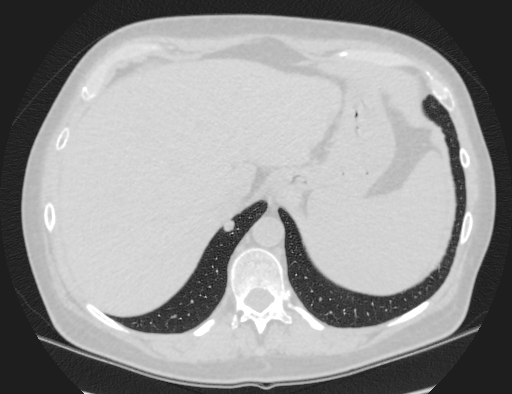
Chest CT, whole-chest slice followed by magnified views.
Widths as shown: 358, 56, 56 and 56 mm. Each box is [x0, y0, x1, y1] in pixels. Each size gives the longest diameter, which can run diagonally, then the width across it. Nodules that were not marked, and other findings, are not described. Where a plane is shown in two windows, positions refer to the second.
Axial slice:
This slice shows a solid lung nodule of about 1.0 x 0.8 cm in the right lower lung. Location on the image: [224, 220, 235, 232].
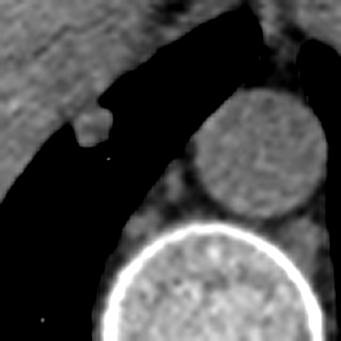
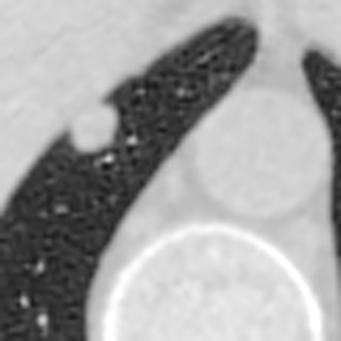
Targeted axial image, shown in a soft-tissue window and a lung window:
There is a solid lung nodule in the right lower zone, measuring about 1.0 x 0.8 cm. It is of uniform soft-tissue density and hides the vessels within it. Location on the image: [72, 102, 121, 157].
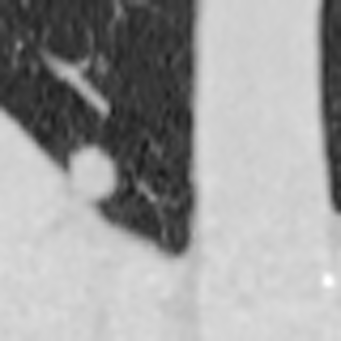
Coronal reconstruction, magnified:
This plane shows an oval solid lung nodule of about 1.0 x 0.7 cm in the right lower zone. Position: [73, 146, 120, 200].
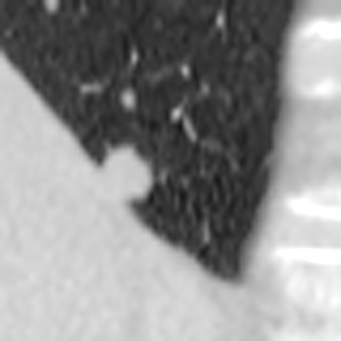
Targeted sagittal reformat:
Solid lung nodule in the right lower zone, about 1.0 x 0.7 cm. Its bounding box is [106, 146, 156, 200].
Impression: Solid lung nodule in the right lower zone. It has a volume of about 340 mm³ and a craniocaudal extent of 9 mm.